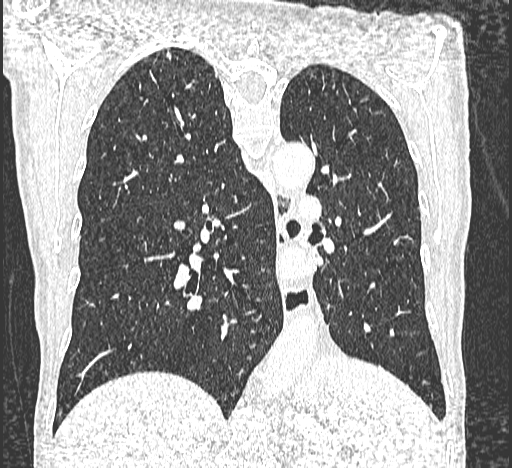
CT of the chest, coronal reformat, lung window.
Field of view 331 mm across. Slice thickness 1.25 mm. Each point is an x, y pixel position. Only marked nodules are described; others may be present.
Description: There is a nodule in the apical zone of the right lung, measuring about 6 by 4 mm. Location on the image: (169, 54).
Conclusion: Right apical lung: nodule, 6 mm.